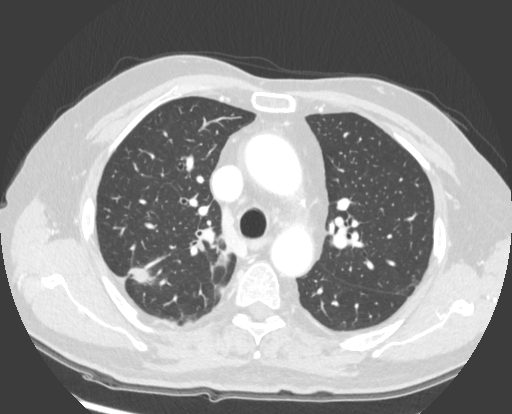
CT of the lungs with intravenous contrast, transverse slice, lung window.
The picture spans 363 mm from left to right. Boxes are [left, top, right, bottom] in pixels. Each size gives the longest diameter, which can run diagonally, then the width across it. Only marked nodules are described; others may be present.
Description: This slice shows a solid nodule of about 14 by 10 mm in the right lung. Position: [130, 270, 148, 282].